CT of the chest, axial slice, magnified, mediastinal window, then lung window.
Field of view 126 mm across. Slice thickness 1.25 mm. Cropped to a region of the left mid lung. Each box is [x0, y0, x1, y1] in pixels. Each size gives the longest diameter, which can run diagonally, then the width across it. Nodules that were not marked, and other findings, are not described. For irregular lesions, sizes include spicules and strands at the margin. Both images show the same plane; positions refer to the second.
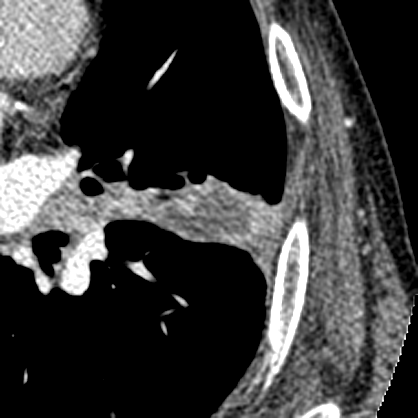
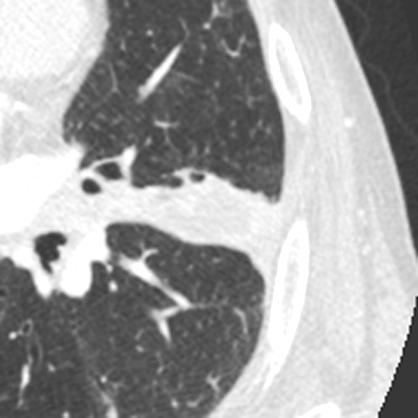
Findings: Solid lung mass in the left mid lung, about 56 x 36 mm. It is of soft-tissue attenuation, about 50 HU. Position: [108, 171, 284, 278].
IMPRESSION: 56 mm solid lung mass in the mid zone of the left lung.